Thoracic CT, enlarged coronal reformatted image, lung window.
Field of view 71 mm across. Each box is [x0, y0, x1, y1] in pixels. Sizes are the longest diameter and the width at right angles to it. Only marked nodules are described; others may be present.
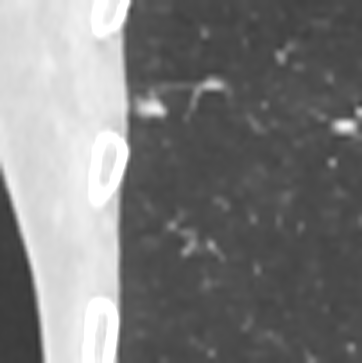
- Findings: Solid nodule in the lung, about 5 x 3 mm.
- Position: [139, 102, 161, 114].